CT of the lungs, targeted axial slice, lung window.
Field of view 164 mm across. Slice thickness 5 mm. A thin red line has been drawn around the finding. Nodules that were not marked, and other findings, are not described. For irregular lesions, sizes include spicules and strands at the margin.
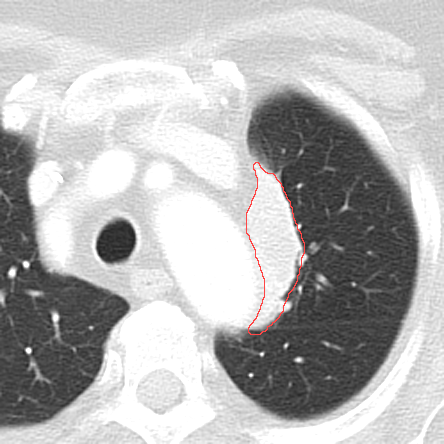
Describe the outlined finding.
Elongated opacity in the lung, abutting the mediastinal or hilar structures, about 62 x 21 mm.
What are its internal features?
It is of uniform soft-tissue density and hides the vessels within it.